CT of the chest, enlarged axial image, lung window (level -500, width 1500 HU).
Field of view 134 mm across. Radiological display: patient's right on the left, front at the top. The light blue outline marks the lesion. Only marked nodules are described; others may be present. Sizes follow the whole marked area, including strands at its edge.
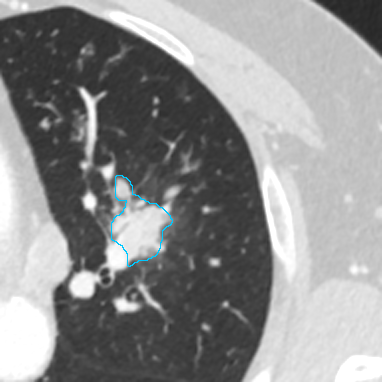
FINDINGS: This slice shows a solid mass of about 3.1 x 2.1 cm in the lung.